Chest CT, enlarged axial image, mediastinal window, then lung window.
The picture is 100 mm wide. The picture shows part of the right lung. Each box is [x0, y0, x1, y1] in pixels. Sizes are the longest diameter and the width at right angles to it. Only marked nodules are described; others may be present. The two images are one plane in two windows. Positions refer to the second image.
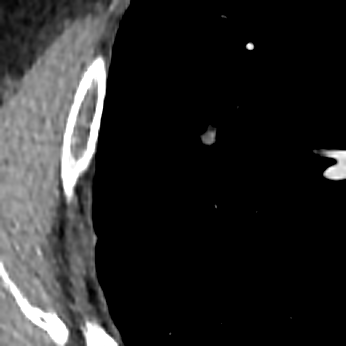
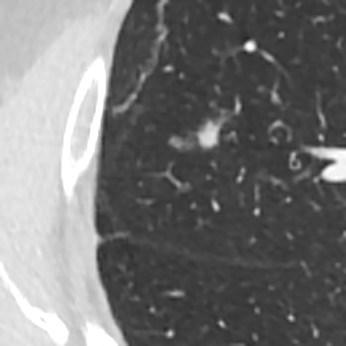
Description: There is a nodule in the right lung, surrounded by aerated lung, measuring about 1.4 x 0.8 cm. Position: [191, 113, 232, 151].
Conclusion: Nodule in the right lung, 1.4 cm.